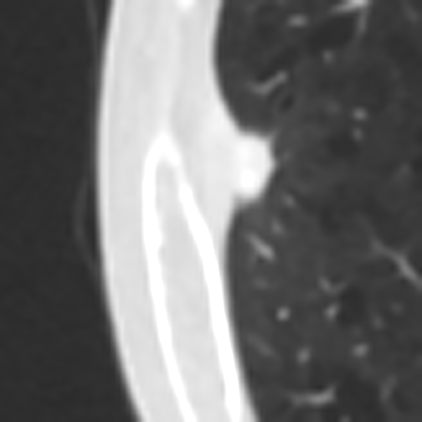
CT of the lungs, axial image, magnified, lung window settings.
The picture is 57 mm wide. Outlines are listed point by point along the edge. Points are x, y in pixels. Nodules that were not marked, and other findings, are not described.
Findings: An oval solid nodule is seen in the lung, abutting the pleura; it measures about 0.9 x 0.6 cm on this slice. It is dense throughout, with no ground-glass part. Its edge follows (245, 139) (232, 162) (232, 187) (255, 203) (271, 188) (272, 164) (260, 140).